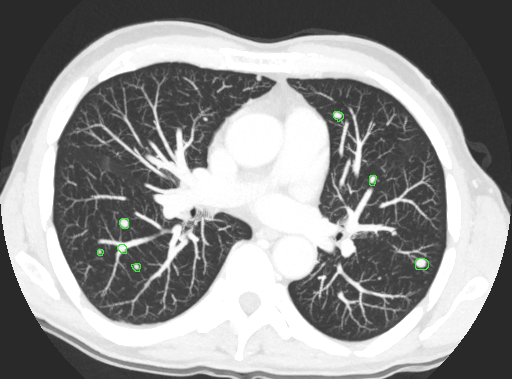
Chest CT, contrast-enhanced, axial MIP over 11 mm, lung window (level -550, width 1400 HU).
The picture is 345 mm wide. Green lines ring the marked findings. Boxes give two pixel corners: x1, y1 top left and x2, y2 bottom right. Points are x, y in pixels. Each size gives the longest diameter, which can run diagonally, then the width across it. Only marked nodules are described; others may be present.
Seven nodules are seen on this projection. (1) 4 mm pulmonary nodule in the right mid lung, posterior, at (100, 252). (2) 6 by 4 mm pulmonary nodule in the right mid zone, within x1=118 y1=245 x2=125 y2=252. (3) 6 mm pulmonary nodule in the right mid zone, within x1=120 y1=219 x2=127 y2=227. (4) 5 mm pulmonary nodule in the right mid zone, posteriorly, within x1=132 y1=264 x2=139 y2=270. (5) Pulmonary nodule, 6 mm, in the left mid lung, anterior, within x1=334 y1=112 x2=342 y2=120. (6) 6 by 4 mm pulmonary nodule in the left mid zone, at (372, 179). (7) Solid pulmonary nodule, 8 mm, in the left mid zone, within x1=416 y1=259 x2=427 y2=268.